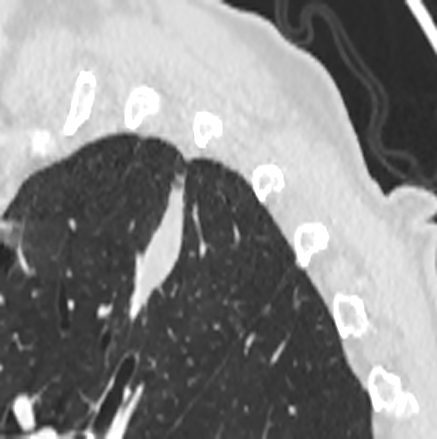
Thoracic CT, targeted sagittal reformat, lung window.
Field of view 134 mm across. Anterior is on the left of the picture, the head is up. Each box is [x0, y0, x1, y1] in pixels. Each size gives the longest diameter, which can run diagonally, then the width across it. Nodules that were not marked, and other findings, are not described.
This plane shows a band-like opacity of about 4.0 x 1.0 cm in the lung. It is dense throughout, with no ground-glass part. Position: [133, 187, 186, 308].